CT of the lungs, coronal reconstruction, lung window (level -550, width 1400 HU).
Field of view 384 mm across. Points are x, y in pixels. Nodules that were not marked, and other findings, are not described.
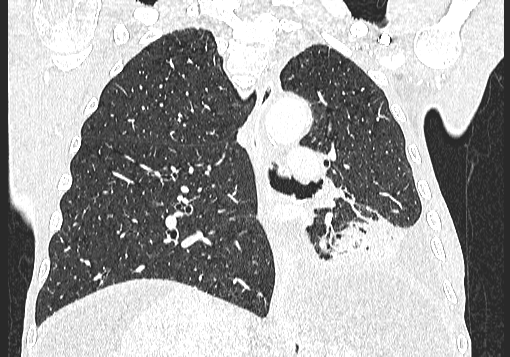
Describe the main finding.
A pulmonary nodule is seen in the left lung; it measures about 4 mm on this plane.
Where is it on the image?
It lies at (395, 210).